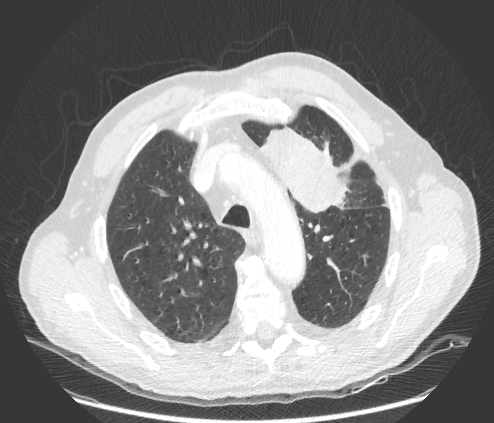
CT of the chest, contrast-enhanced, series of five axial images, cranial to caudal, lung window settings.
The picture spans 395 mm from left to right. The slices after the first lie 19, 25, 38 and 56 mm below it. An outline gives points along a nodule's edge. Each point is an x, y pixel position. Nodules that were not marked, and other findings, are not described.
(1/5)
This slice shows a solid mass of about 78 x 46 mm in the left upper zone, abutting the mediastinal or hilar structures. It is of uniform soft-tissue density and hides the vessels within it. Its outline runs through 269,134 266,144 260,149 302,206 319,211 341,200 346,187 336,175 327,151 317,149 289,129.
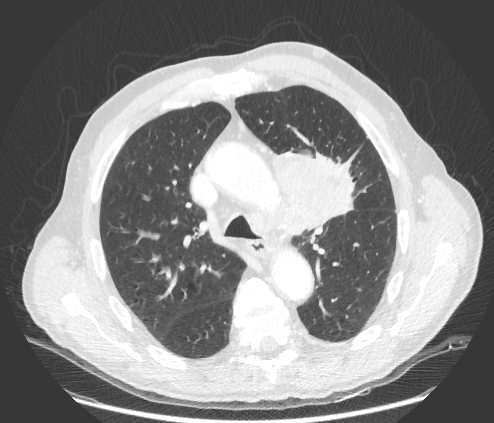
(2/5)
This slice shows a solid mass of about 74 x 73 mm in the left upper lung, against the mediastinum or hilum. Its edge follows 275,158 275,175 289,202 286,225 293,232 315,228 327,219 352,209 353,182 348,174 350,159 339,166 317,154 315,161 309,156 290,153.
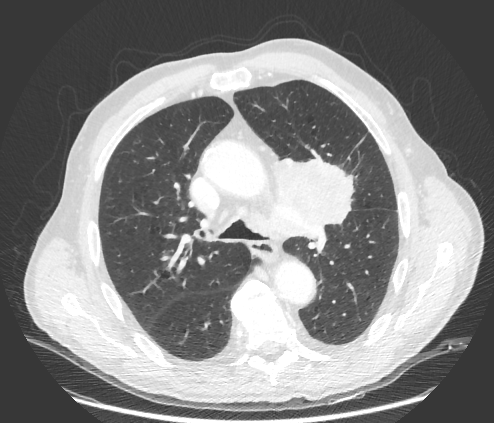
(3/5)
Solid mass in the upper zone of the left lung, against the mediastinum or hilum, about 73 x 69 mm. Its edge follows 275,163 279,200 273,223 284,233 317,238 324,224 339,223 348,212 351,176 345,176 336,167 318,161.
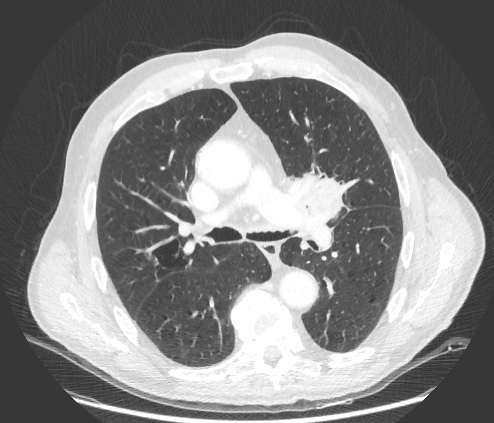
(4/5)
Solid mass in the upper zone of the left lung, about 43 x 40 mm. Its edge follows 302,178 302,186 297,193 299,206 307,215 312,217 322,217 326,222 333,213 342,206 341,195 348,186 337,184 331,180 320,181 314,177.
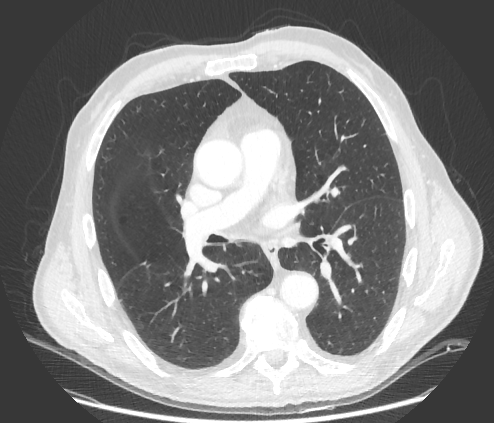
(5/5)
No nodule is marked on this slice.
Conclusion: Solid mass in the upper zone of the left lung, up to 78 mm on these images.